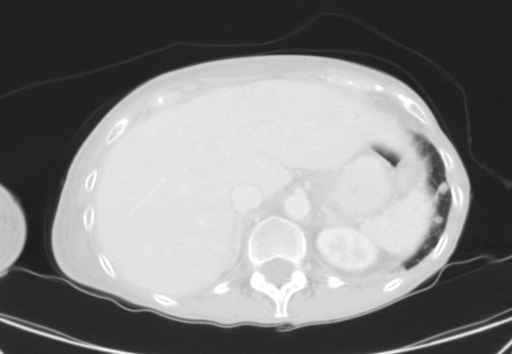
Thoracic CT with intravenous contrast, axial slice, lung window (level -450, width 1500 HU).
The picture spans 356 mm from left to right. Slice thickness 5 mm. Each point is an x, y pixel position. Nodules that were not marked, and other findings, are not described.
FINDINGS: Two nodules are seen on this slice. (1) 9 x 7 mm nodule in the basal zone of the left lung, at (439, 219). (2) 11 x 7 mm nodule in the basal zone of the left lung, at (444, 187).
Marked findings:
Two pulmonary nodules in the left lung, the largest 11 mm on this slice.